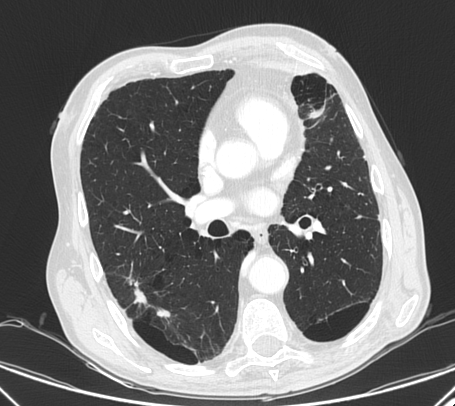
CT of the lungs, contrast-enhanced, six axial slices from top to bottom, lung window settings.
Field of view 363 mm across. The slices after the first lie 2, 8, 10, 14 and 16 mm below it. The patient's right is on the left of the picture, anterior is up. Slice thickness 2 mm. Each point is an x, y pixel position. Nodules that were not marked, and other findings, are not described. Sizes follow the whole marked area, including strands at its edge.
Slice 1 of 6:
At least two nodules are seen on this slice. (1) 21 by 11 mm irregular nodule or cluster of touching nodules in the right mid lung, posteriorly, at (140, 298). (2) 11 by 8 mm solid lung nodule in the right mid lung, posterior, at (162, 313).
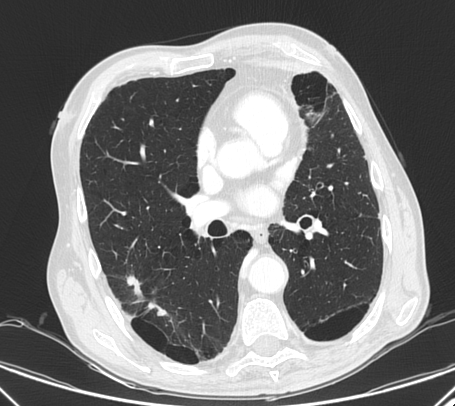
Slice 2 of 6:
This slice shows at least three nodules. (1) 18 by 10 mm irregular nodule or cluster of touching nodules in the right mid zone, posterior, at (131, 280). (2) Solid lung nodule, 5 mm, in the mid zone of the right lung, posterior, at (151, 305). (3) 8 mm solid lung nodule in the right mid lung, posterior, at (162, 312).
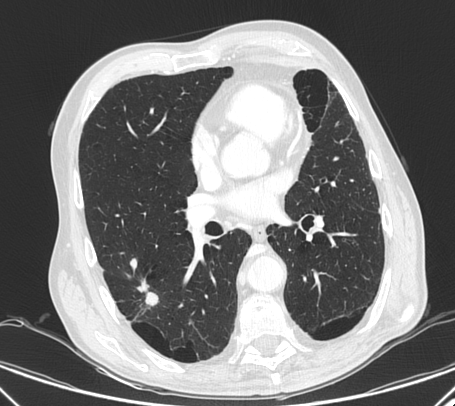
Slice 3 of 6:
Three nodules are seen on this slice. (1) Solid lung nodule, 9 by 6 mm, in the mid zone of the right lung, posterior, at (134, 263). (2) Solid lung nodule, 11 by 6 mm, in the right mid zone, posterior, at (144, 285). (3) 12 by 12 mm solid lung nodule in the mid zone of the right lung, posteriorly, at (152, 299).
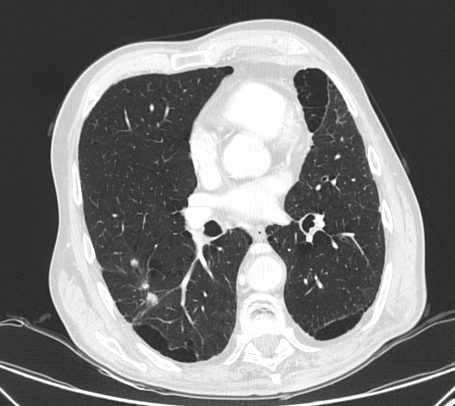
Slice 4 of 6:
At least three nodules are seen on this slice. (1) Solid lung nodule, 6 mm, in the right mid lung, posterior, at (134, 263). (2) Irregular nodule or cluster of touching nodules, 8 by 6 mm, in the right mid lung, posteriorly, at (145, 286). (3) Solid lung nodule, 12 by 9 mm, in the right mid lung, posteriorly, at (152, 299).
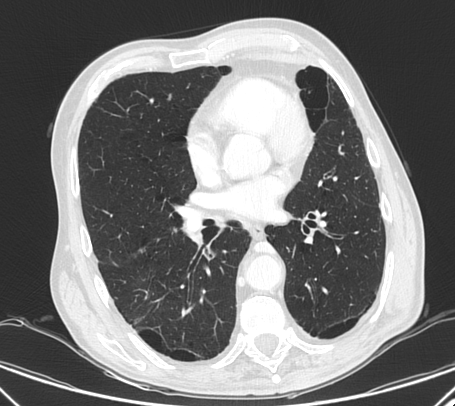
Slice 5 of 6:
A solid lung nodule is seen in the mid zone of the right lung; it measures about 4 mm on this slice. It is larger on the slices below. It lies at (175, 230).
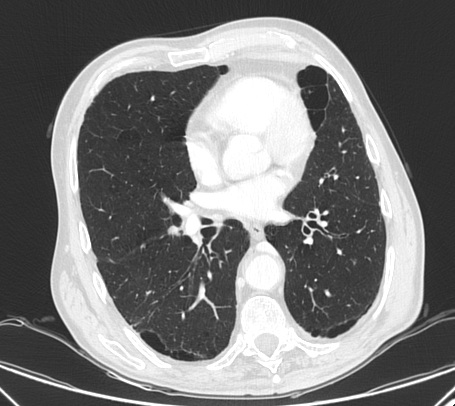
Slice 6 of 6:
This slice shows a solid lung nodule of about 6 mm in the right mid lung. This slice passes near its upper edge. Position: (175, 229).
IMPRESSION: Multiple pulmonary nodules in the right lung.